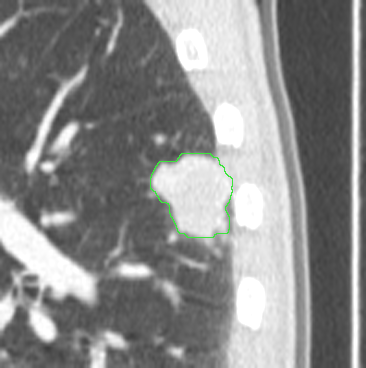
CT of the lungs, sagittal reformatted image, magnified, lung window (level -600, width 1600 HU).
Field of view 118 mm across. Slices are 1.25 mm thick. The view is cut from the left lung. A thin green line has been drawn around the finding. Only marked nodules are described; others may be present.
There is a solid mass in the left lung, measuring about 31 by 25 mm.